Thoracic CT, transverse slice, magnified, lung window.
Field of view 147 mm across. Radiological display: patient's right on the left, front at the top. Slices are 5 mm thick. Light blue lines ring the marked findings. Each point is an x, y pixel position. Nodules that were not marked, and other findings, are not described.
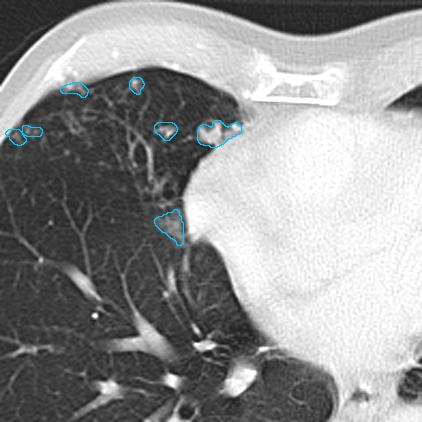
At least seven nodules are seen on this slice. (1) 6 x 4 mm nodule, in contact with the chest wall pleura, at (16, 136). (2) 6 x 3 mm nodule, at (28, 131). (3) 9 x 4 mm cluster of touching nodules or irregular nodule, abutting the pleura, at (79, 88). (4) Nodule, 5 mm, at (136, 84). (5) 7 x 5 mm lesion, at (166, 130). (6) 12 x 8 mm nodule, at (171, 223). (7) 15 x 8 mm cluster of touching nodules or irregular nodule, at (217, 135).